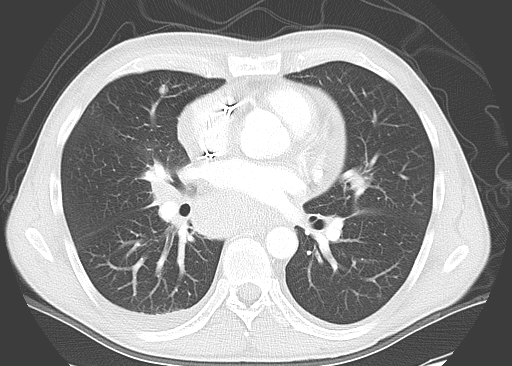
Thoracic CT with intravenous contrast, axial image, lung window settings.
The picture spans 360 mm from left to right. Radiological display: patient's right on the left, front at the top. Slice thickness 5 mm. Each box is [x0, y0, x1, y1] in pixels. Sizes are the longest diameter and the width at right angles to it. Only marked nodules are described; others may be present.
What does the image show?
A solid nodule is seen in the right lung, anteriorly; it measures about 0.8 x 0.7 cm on this slice.
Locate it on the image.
Position: [159, 84, 168, 94].